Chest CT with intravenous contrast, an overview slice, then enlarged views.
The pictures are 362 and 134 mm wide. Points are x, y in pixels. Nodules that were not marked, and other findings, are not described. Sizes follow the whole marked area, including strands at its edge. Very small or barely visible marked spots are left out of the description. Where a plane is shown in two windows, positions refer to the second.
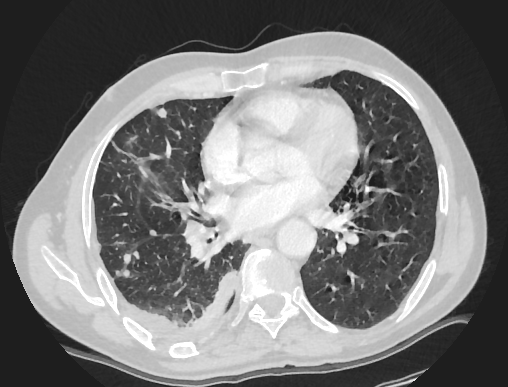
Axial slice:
This slice shows at least four lesions. (1) 1.0 x 0.7 cm nodule in the right lower lung, posteriorly, close to the pleura, at (126, 273). (2) 1.4 x 1.1 cm irregular nodule or cluster of touching nodules in the right lower lung, posteriorly, at (127, 258). (3) 0.6 x 0.3 cm nodule in the right lower lung, away from the chest wall, at (153, 233). (4) 5.2 x 1.6 cm elongated opacity in the right lower lobe, posteriorly, at (231, 282).
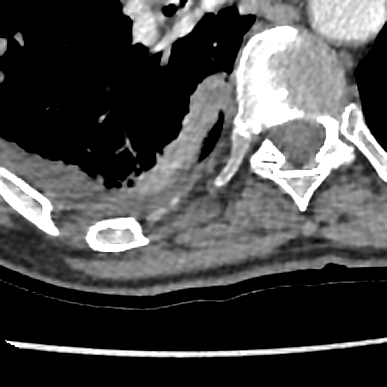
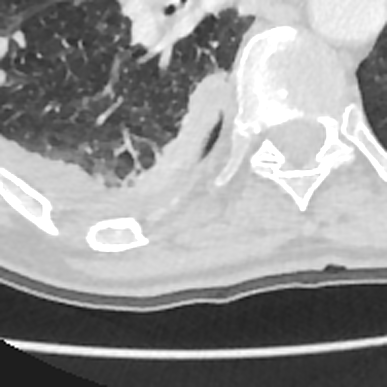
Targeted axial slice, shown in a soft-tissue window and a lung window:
There is an elongated opacity in the right lower lobe, measuring about 5.2 x 1.6 cm. It is of uniform soft-tissue density and hides the vessels within it. On the soft-tissue window it remains visible, about 60 HU.
Conclusion: Multiple pulmonary lesions in the right lung.